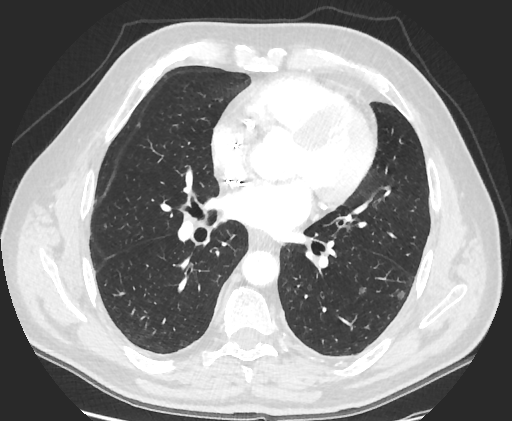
CT of the lungs with intravenous contrast, axial image, lung window settings.
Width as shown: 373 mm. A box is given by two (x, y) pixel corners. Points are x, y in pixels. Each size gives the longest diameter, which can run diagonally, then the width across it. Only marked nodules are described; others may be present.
Two nodules are seen on this slice. (1) 6 by 4 mm nodule in the left lung, posteriorly, surrounded by aerated lung, at (362, 290). (2) Nodule, 7 by 4 mm, in the left lung, posteriorly, abutting the pleura, within (398, 292)-(404, 299).